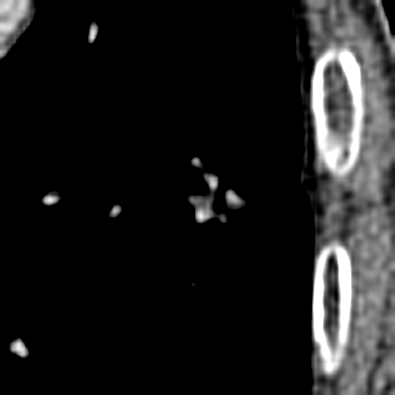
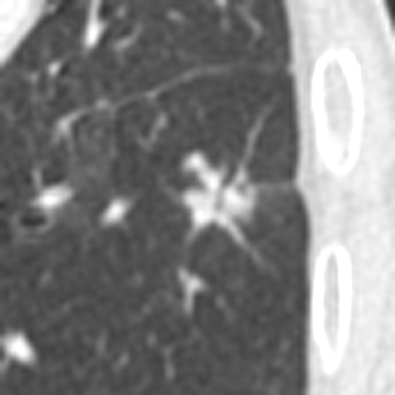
Chest CT, targeted axial slice, shown in a soft-tissue window and a lung window.
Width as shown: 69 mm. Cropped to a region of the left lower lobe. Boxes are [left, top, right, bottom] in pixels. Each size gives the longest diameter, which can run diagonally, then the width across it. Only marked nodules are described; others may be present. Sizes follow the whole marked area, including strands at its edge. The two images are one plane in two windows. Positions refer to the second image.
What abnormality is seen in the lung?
There is an irregular nodule or cluster of touching nodules in the left lower lobe, close to the pleura, measuring about 16 by 14 mm.
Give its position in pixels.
It lies within [180, 152, 256, 229].